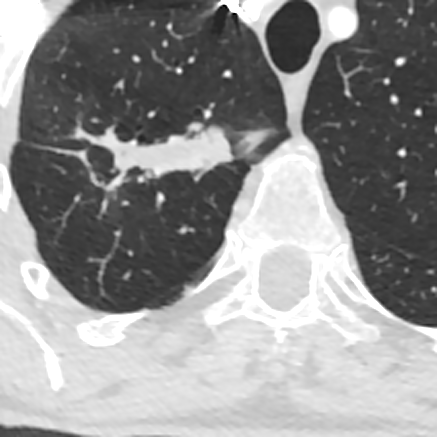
Thoracic CT, enlarged transverse slice, lung window.
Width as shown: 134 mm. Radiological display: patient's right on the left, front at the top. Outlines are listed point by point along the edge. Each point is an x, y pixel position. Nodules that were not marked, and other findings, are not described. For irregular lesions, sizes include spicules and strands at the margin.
Lobulated or irregular solid mass in the lung, surrounded by aerated lung, about 48 x 23 mm. Outline: 230,157 226,141 213,129 197,140 172,137 147,148 121,144 110,130 100,139 76,134 114,151 122,172 110,188 134,163 161,173 210,167. A lung mass over 3 cm is treated as cancer until proven otherwise and usually needs PET/CT and tissue sampling.